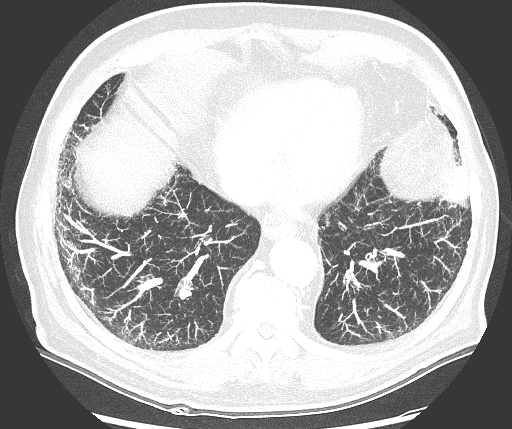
CT of the lungs, contrast-enhanced, axial maximum intensity projection, 10 mm slab, lung window.
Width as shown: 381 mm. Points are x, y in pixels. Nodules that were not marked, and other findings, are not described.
On this image: There is a solid mass in the lower zone of the left lung, measuring about 34 by 25 mm. It lies at (459, 189).
Conclusion: 34 mm solid mass in the lower zone of the left lung.